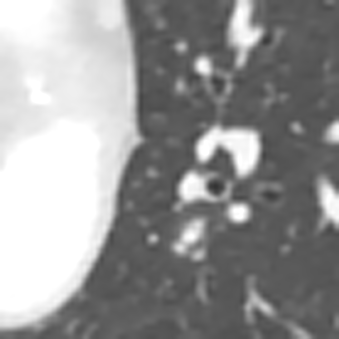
Chest CT, targeted axial image, lung window settings.
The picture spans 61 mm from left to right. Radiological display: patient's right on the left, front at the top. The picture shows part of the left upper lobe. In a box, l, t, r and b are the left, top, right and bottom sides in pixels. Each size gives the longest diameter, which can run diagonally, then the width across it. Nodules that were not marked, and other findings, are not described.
Cluster of touching nodules or irregular nodule in the left upper lobe, about 0.8 x 0.6 cm. Position: l=177, t=221, r=210, b=264.